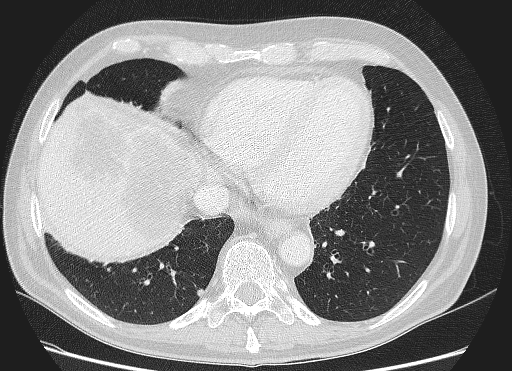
CT of the chest, contrast-enhanced, transverse slice, lung window settings.
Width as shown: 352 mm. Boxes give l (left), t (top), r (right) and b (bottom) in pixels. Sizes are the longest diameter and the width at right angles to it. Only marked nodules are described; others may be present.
This slice shows a solid nodule of about 6 x 4 mm in the right basal lung, posterior. Its bounding box is l=196, t=289, r=204, b=295.